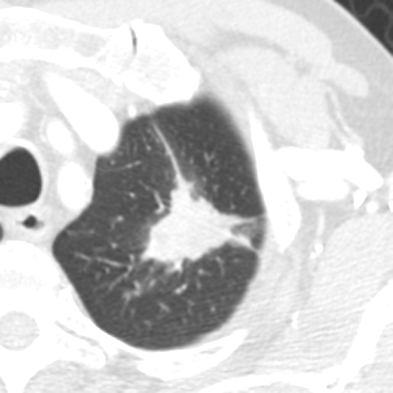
CT of the lungs, magnified axial slice, lung window settings.
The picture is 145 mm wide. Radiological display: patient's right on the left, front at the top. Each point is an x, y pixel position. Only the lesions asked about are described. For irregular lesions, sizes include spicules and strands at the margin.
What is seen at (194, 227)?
Irregular solid mass, about 45 by 36 mm.